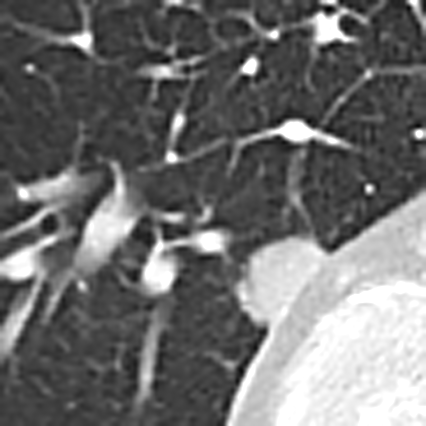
Thoracic CT, axial image, magnified, lung window.
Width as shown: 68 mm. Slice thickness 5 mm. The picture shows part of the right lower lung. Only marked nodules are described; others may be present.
FINDINGS: Nodule in the lower zone of the right lung, about 13 x 9 mm.